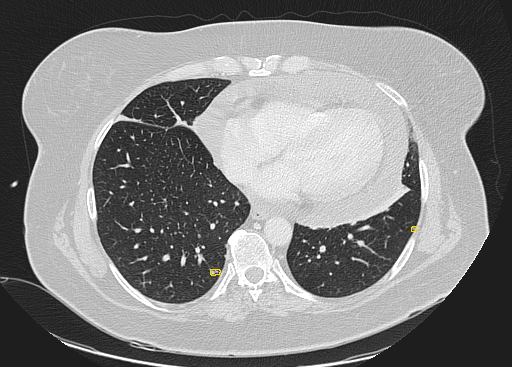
CT of the lungs, contrast-enhanced, transverse slice, lung window settings.
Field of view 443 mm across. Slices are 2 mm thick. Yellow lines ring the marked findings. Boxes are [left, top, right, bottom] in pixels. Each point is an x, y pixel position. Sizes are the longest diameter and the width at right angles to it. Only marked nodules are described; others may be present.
On this image: There are two pulmonary nodules on this slice. (1) Nodule, 7 by 4 mm, posterior, within [211, 270, 219, 274]. (2) 4 mm nodule in the left lower zone, in contact with the chest wall pleura, at (414, 228).
Summary: Multiple pulmonary nodules, up to 7 mm here.